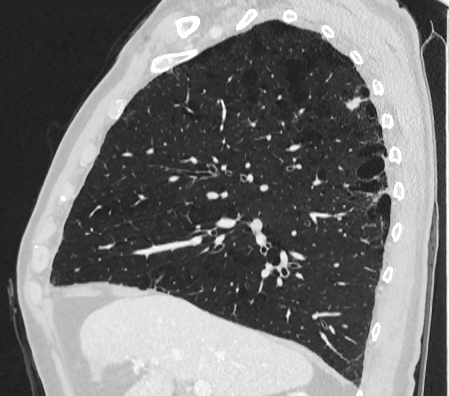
CT of the chest, contrast-enhanced, sagittal reformatted image, lung window (level -450, width 1500 HU).
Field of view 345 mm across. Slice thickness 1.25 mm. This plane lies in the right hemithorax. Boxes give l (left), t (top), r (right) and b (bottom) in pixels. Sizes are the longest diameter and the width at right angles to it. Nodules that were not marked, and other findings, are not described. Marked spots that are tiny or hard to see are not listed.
On this image: This plane shows a solid lesion of about 1.0 x 0.9 cm in the right mid zone. It is dense throughout, with no ground-glass part. Its bounding box is l=251, t=218, r=261, b=229.
Impression: Right mid lung: solid lesion, 0.9 cm in average diameter.